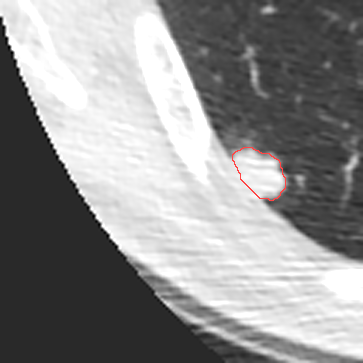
CT of the lungs, transverse slice, magnified, lung window.
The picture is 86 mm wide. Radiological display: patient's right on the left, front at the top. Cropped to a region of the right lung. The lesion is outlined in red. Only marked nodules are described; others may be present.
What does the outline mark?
There is a solid lung nodule in the right lung, measuring about 14 x 9 mm.